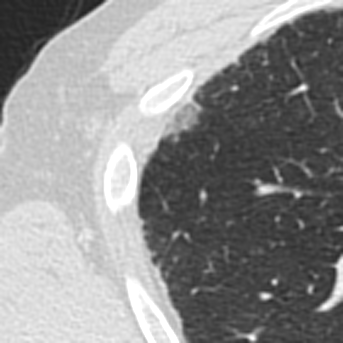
CT of the chest, series of eight enlarged axial images, cranial to caudal, lung window (level -500, width 1500 HU).
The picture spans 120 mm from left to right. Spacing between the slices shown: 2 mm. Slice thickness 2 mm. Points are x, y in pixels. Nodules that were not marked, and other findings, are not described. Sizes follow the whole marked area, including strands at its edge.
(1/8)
Nodule in the lung, about 1.7 x 0.7 cm. This slice passes near its upper edge.
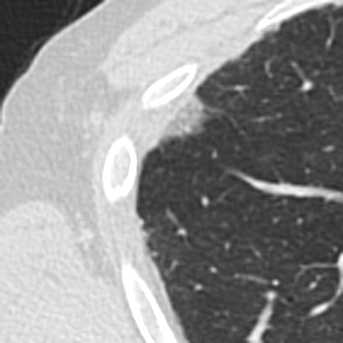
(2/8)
The nodule measures about 2.1 x 0.9 cm here.
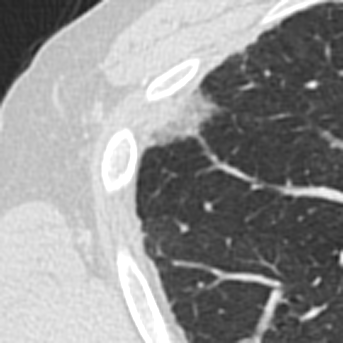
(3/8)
It measures about 2.8 x 1.2 cm on this slice.
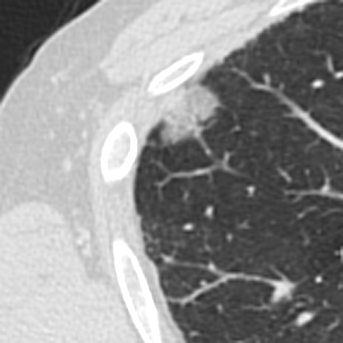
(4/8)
At this level it is about 2.4 x 1.4 cm.
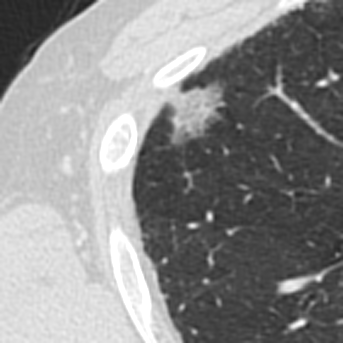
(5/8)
The nodule measures about 2.5 x 1.8 cm here.
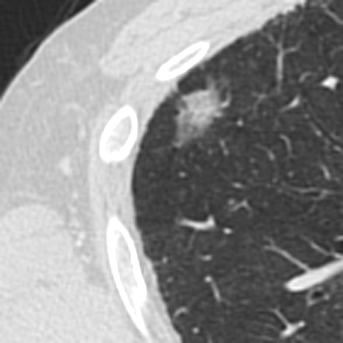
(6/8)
At this level it is about 2.6 x 1.5 cm.
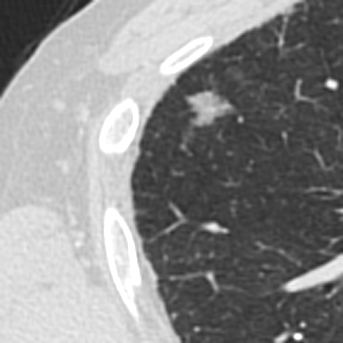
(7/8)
It measures about 1.7 x 1.3 cm on this slice.
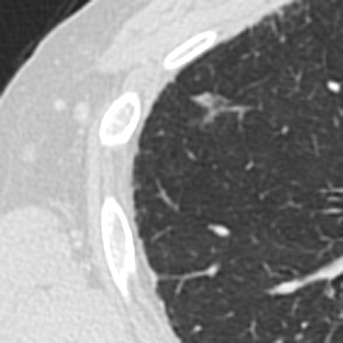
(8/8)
It measures about 0.9 x 0.4 cm on this slice. It is larger on the slices above. It lies at (206, 99).
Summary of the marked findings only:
Nodule in the lung. It measures 2.5 x 1.8 cm on its widest slice and 15 mm from top to bottom, volume about 2.4 mL.